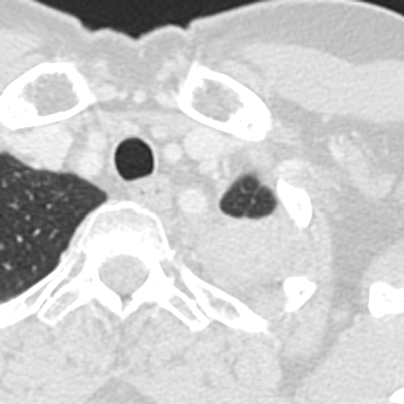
Thoracic CT, eight enlarged axial slices from top to bottom, lung window.
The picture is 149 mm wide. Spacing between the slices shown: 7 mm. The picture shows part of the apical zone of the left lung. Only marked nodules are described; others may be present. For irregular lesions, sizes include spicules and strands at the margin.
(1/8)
This slice shows a solid mass of about 43 by 34 mm in the left apical zone.
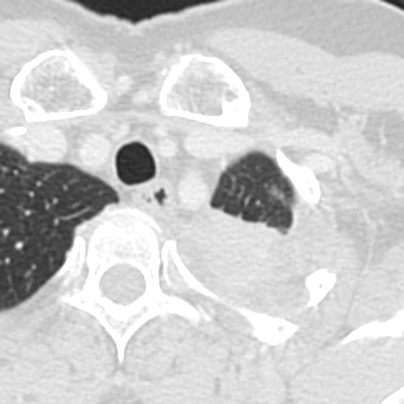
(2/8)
The mass measures about 46 by 39 mm here. It is of uniform soft-tissue density and hides the vessels within it.
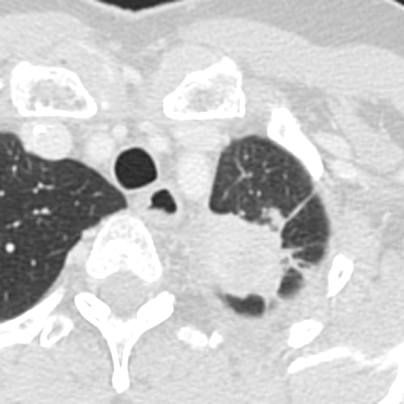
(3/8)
The mass measures about 42 by 31 mm here.
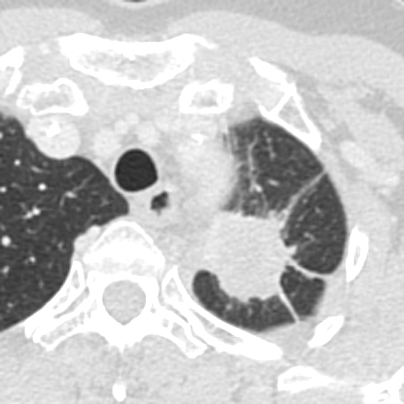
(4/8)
It measures about 37 by 35 mm on this slice.
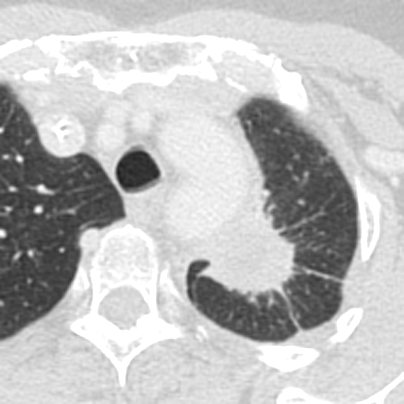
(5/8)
At this level it is about 40 by 34 mm.
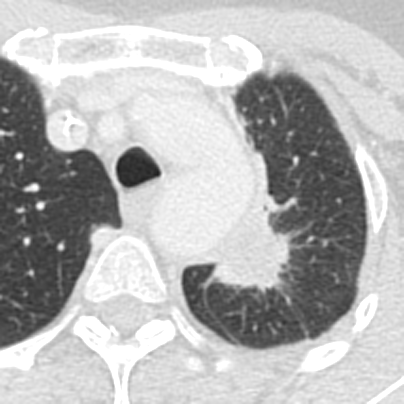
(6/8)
The mass measures about 46 by 26 mm here.
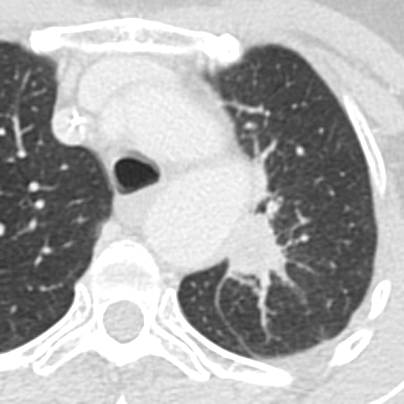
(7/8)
At this level it is about 26 by 24 mm. It is larger on the slices above.
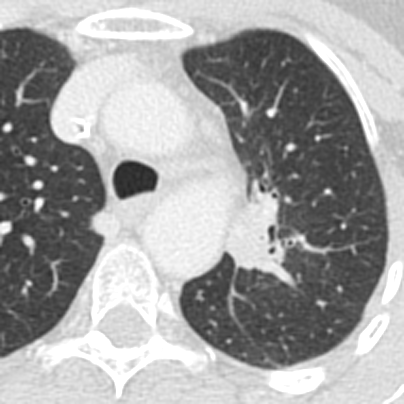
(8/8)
It measures about 30 by 23 mm on this slice. It is larger on the slices above.
IMPRESSION: Solid mass in the left apical lung, up to 46 mm on these images.